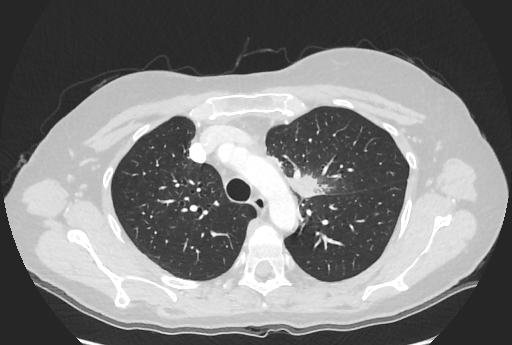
CT of the lungs, contrast-enhanced, axial slice, lung window settings.
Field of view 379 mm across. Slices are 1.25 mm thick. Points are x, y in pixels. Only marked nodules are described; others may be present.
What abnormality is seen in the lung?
A solid mass is seen in the left lung; it measures about 24 by 16 mm on this slice. It is larger on the slices above.
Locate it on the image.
It lies at (304, 187).